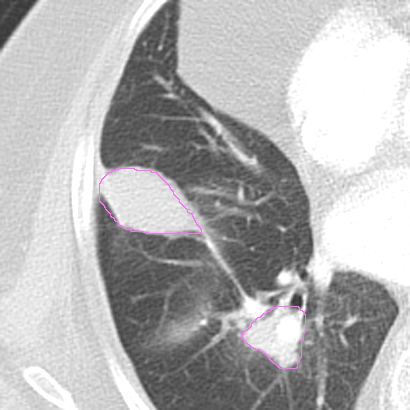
CT of the lungs, magnified transverse slice, lung window.
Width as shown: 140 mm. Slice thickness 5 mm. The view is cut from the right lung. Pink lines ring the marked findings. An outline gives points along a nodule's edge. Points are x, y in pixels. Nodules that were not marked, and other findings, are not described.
There are two pulmonary lesions on this slice. (1) Solid lesion, 37 x 21 mm, in the right lung, outline (103, 180) (101, 200) (112, 215) (126, 227) (146, 231) (199, 231) (190, 215) (155, 174) (117, 170). (2) 22 x 21 mm solid mass in the right lung, outline (274, 309) (258, 319) (244, 333) (246, 341) (265, 351) (280, 366) (295, 366) (299, 356) (303, 315) (297, 308).